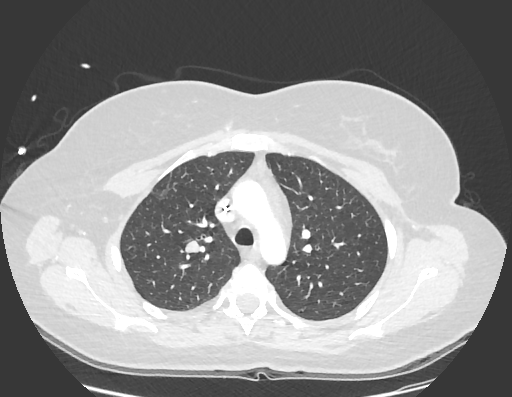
Chest CT, contrast-enhanced, an overview slice, then enlarged views.
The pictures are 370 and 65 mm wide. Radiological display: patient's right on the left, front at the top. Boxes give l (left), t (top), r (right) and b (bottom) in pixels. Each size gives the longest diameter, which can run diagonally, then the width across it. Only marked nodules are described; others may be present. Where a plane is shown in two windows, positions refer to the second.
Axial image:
There is a solid pulmonary nodule in the right lung, away from the chest wall, measuring about 11 by 9 mm. Position: l=185, t=241, r=199, b=253.
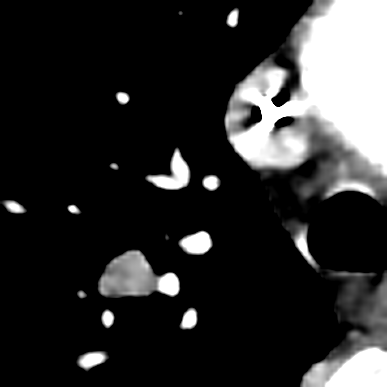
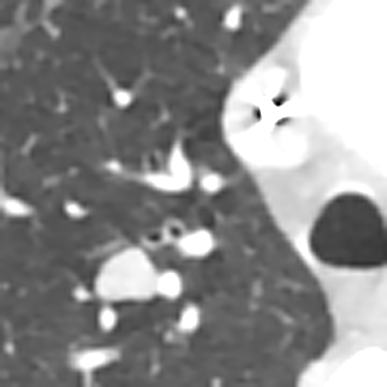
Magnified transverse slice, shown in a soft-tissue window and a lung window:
It measures about 11 by 9 mm on this slice. It lies within l=95, t=249, r=158, b=304.
Conclusion: Solid pulmonary nodule in the right lung, up to 11 mm on these images.